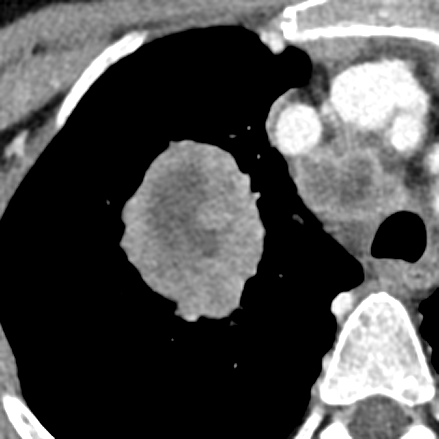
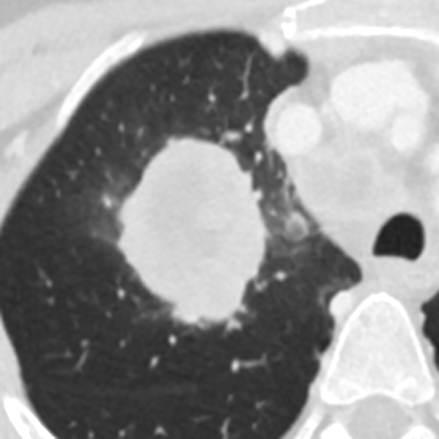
CT of the lungs, one mass in several planes.
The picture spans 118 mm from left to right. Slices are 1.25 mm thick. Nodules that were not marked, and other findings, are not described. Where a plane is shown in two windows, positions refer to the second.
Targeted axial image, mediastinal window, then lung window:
A solid mass is seen in the lung; it measures about 53 x 41 mm on this slice. On the soft-tissue window it remains visible, about 60 HU.
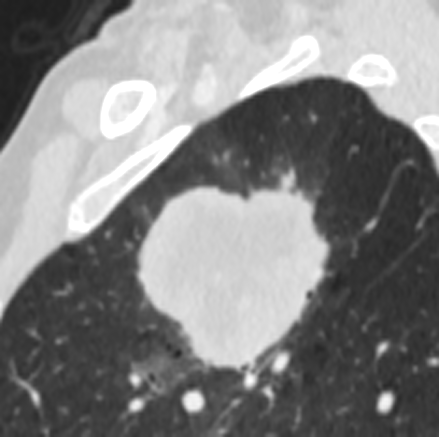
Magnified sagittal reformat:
It measures about 55 x 48 mm on this plane.
Conclusion: Solid mass in the lung. It is 53 x 41 mm at its widest and spans 51 mm craniocaudally.